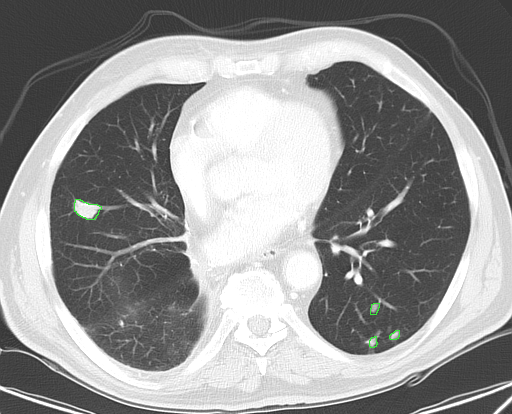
CT of the chest, transverse slice, lung window (level -600, width 1500 HU).
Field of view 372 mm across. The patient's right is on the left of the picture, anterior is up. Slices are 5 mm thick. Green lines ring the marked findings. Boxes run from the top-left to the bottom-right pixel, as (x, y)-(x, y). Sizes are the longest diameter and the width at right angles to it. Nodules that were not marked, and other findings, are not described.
FINDINGS: This slice shows four pulmonary nodules. (1) 1.9 x 1.2 cm solid nodule in the right lung, away from the chest wall, within (75, 200)-(100, 218). (2) 0.7 x 0.5 cm nodule in the left lower zone, posterior, peripheral, within (370, 337)-(376, 346). (3) Nodule, 0.9 x 0.6 cm, in the lower zone of the left lung, posteriorly, surrounded by aerated lung, within (371, 304)-(378, 313). (4) 0.8 x 0.4 cm nodule in the left lower lung, posteriorly, close to the pleura, within (390, 331)-(398, 338).
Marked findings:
Multiple pulmonary nodules in both lungs, up to 1.9 cm here.